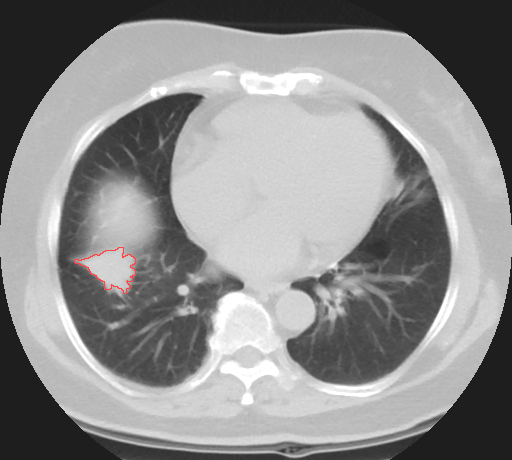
CT of the lungs, non-contrast, transverse slice, lung window.
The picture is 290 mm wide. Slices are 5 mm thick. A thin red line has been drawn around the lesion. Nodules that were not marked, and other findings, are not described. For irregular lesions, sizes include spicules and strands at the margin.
Description: This slice shows an irregularly shaped solid lung mass of about 3.5 x 2.4 cm in the right lower zone.
Conclusion: Solid lung mass in the right lower lung, 3.5 cm.